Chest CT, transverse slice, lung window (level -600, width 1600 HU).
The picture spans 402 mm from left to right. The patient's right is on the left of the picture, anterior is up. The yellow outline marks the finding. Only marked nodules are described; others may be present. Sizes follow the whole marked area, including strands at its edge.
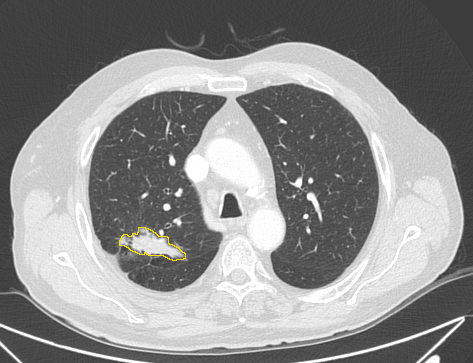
An irregular mass is seen in the right lung, posterior; it measures about 56 x 22 mm on this slice.